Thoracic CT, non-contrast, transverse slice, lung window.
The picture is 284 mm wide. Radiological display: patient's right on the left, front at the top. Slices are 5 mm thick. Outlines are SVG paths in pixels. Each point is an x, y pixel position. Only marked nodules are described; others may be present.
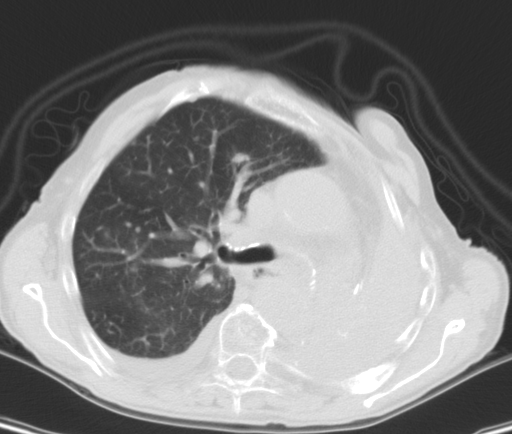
FINDINGS: This slice shows four pulmonary nodules. (1) 4 mm nodule in the right lung, away from the chest wall, at (128, 225). (2) 4 mm nodule in the right lung, away from the chest wall, at (138, 229). (3) 4 mm nodule, surrounded by aerated lung, at (202, 184). (4) 10 by 6 mm nodule, anteriorly, away from the chest wall, outline M231 161L241 163L249 160V157L245 154H238Z.
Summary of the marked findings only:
Four pulmonary nodules, the largest 10 mm on this slice.